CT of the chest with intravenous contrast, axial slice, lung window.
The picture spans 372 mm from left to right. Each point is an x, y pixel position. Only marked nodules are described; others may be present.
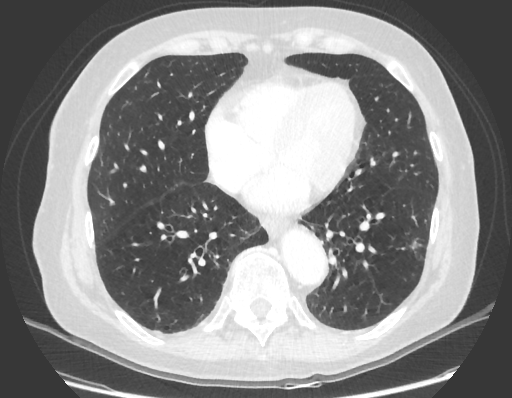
A solid lung nodule is seen in the left lower lung; it measures about 8 by 6 mm on this slice. This slice passes near its upper edge. Position: (415, 245).